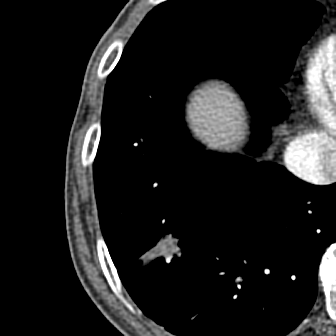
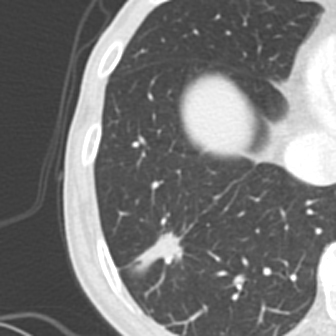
CT of the chest, transverse slice, magnified, mediastinal window, then lung window.
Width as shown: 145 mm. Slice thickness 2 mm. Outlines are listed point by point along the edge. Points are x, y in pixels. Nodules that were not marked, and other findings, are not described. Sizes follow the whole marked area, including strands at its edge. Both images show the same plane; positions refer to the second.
This slice shows an irregular solid nodule of about 1.8 x 1.1 cm in the lung. It is of uniform soft-tissue density and hides the vessels within it. On the soft-tissue window it remains visible, about 30 HU. Its edge follows (177, 240) (170, 235) (166, 235) (140, 258) (146, 262) (163, 255) (165, 260) (170, 262) (175, 252) (180, 255) (176, 244).